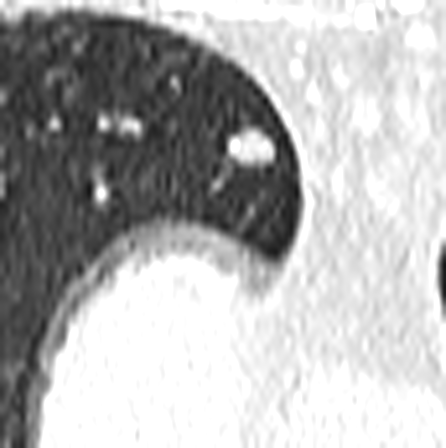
CT of the chest, coronal reformatted image, magnified, lung window settings.
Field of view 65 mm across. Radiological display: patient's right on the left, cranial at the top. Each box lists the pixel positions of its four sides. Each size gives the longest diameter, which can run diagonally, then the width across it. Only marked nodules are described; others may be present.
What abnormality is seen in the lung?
A solid pulmonary nodule is seen; it measures about 7 x 5 mm on this plane.
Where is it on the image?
It lies within left=232, top=129, right=278, bottom=163.